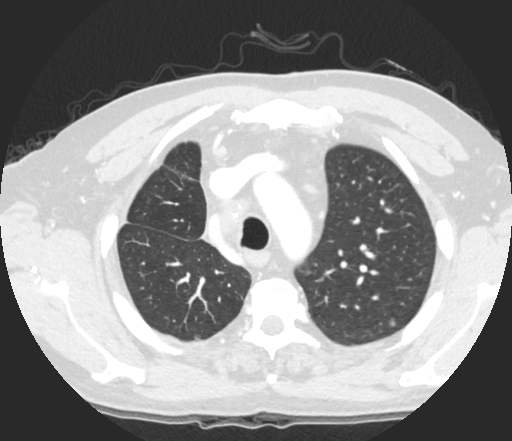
Chest CT, contrast-enhanced, series of four axial images, cranial to caudal, lung window settings.
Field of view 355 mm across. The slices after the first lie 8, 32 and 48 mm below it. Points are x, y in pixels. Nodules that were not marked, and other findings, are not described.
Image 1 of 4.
No marked nodule on this slice.
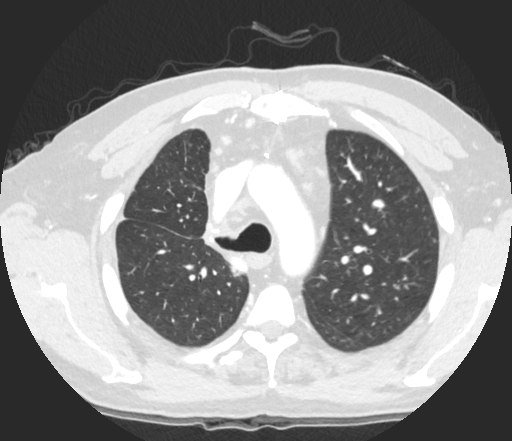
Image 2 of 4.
No nodule is recorded at this level.
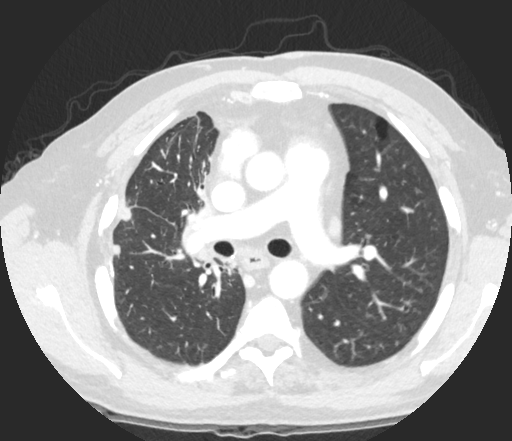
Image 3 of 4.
There is a solid lung nodule in the mid zone of the right lung, measuring about 12 x 7 mm. It lies at (126, 213).
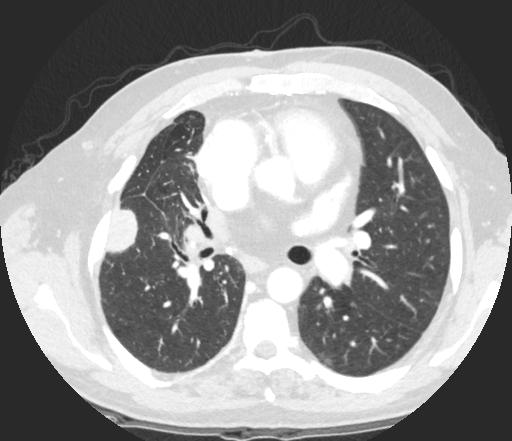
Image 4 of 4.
This slice shows a solid mass of about 42 x 21 mm in the right mid lung, abutting the pleura. It is dense throughout, with no ground-glass part. Position: (124, 228).
IMPRESSION: Solid mass in the right mid lung, up to 42 mm on these images.